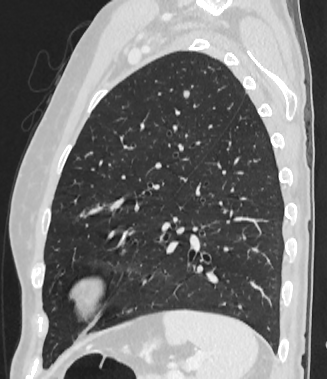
CT of the lungs, contrast-enhanced, sagittal reconstruction, lung window settings.
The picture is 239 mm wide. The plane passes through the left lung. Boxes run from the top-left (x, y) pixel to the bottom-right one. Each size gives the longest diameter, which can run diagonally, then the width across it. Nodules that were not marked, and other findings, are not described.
On this image: This plane shows a solid lung nodule of about 0.7 x 0.5 cm in the left upper lobe. Position: (184, 90) to (190, 98).
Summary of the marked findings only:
0.7 cm solid lung nodule in the left upper lobe.